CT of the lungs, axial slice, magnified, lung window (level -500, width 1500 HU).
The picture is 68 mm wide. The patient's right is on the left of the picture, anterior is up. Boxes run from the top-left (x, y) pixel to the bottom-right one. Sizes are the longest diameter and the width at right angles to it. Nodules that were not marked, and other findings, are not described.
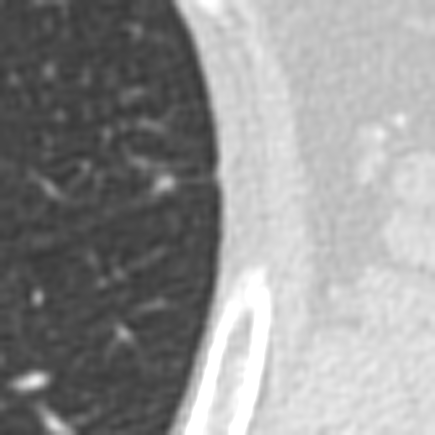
Nodule in the lung, about 3 mm. It is larger on the slices above. It lies within (158, 178) to (177, 193).